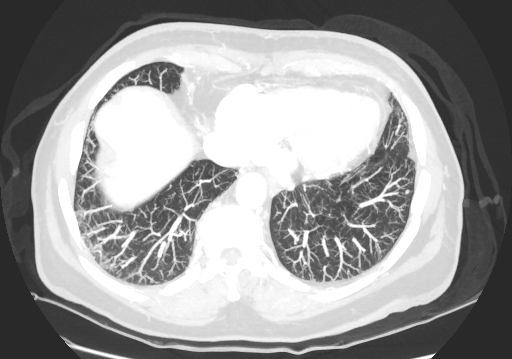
Chest CT with intravenous contrast, axial maximum intensity projection, 12 mm slab, lung window settings.
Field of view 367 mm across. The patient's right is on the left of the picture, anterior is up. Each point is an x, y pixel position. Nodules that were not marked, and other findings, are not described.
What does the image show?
There is a pulmonary nodule in the left lower zone, measuring about 5 mm.
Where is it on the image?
It lies at (408, 191).